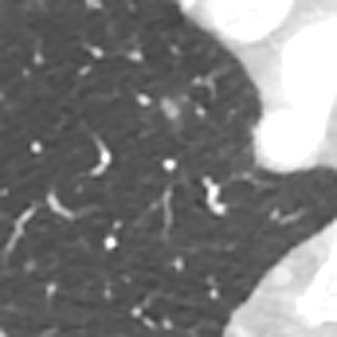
Thoracic CT, enlarged axial slice, lung window (level -600, width 1600 HU).
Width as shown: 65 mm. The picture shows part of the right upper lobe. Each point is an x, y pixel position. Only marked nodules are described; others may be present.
A cluster of touching nodules or irregular nodule is seen in the right upper lobe, surrounded by aerated lung; it measures about 0.7 x 0.4 cm on this slice. Position: (174, 110).